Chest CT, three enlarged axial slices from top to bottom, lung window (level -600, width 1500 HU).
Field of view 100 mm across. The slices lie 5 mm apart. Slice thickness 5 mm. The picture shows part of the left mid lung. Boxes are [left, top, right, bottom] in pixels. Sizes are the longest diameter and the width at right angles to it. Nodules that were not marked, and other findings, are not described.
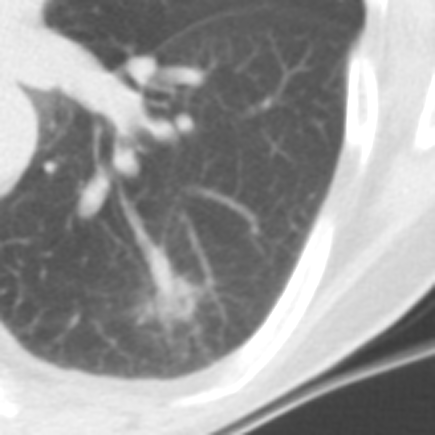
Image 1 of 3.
A lobulated or irregular nodule is seen in the left mid lung, peripheral; it measures about 1.7 x 1.2 cm on this slice. Position: [135, 273, 203, 333].
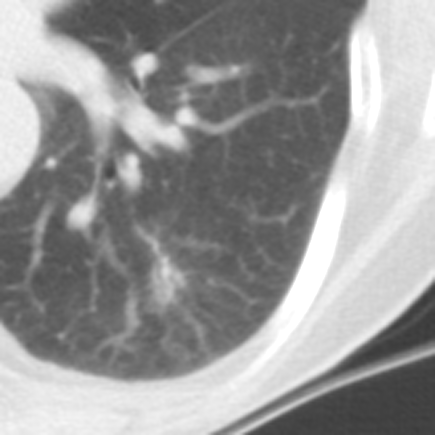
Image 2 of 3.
About 1.3 x 0.9 cm here. It lies within [146, 257, 185, 312].
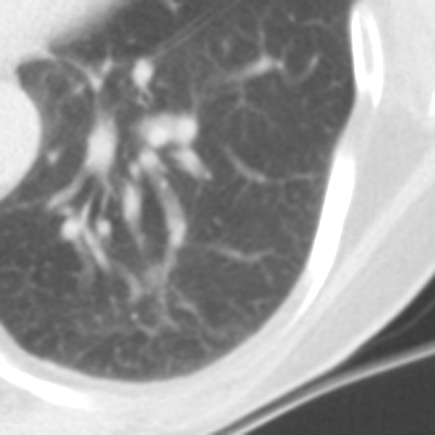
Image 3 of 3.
About 0.7 x 0.6 cm here. It lies within [143, 268, 171, 288].
Impression: Nodule in the mid zone of the left lung, up to 1.7 cm on these images.